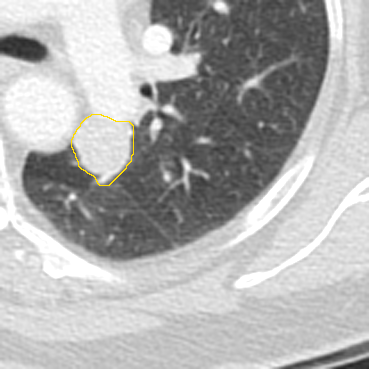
CT of the lungs, enlarged axial slice, lung window settings.
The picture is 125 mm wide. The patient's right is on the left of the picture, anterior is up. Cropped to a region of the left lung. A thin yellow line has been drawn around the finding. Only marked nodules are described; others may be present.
FINDINGS: This slice shows a solid pulmonary nodule of about 24 by 21 mm in the left lung. It is of uniform soft-tissue density and hides the vessels within it.
Conclusion: Solid pulmonary nodule in the left lung, 24 mm.